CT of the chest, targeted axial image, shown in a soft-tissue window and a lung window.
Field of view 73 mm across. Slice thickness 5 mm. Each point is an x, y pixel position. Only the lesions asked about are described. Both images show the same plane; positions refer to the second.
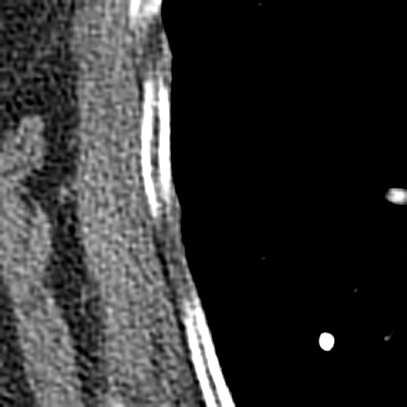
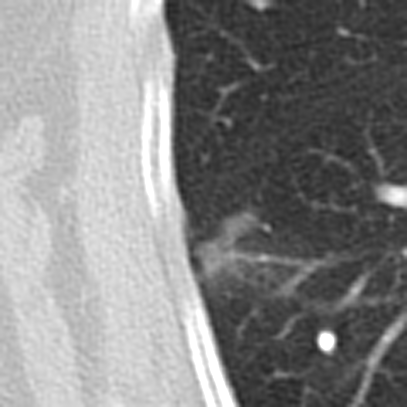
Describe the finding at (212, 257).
Nodule in the lung, against the costal pleura, about 15 x 7 mm.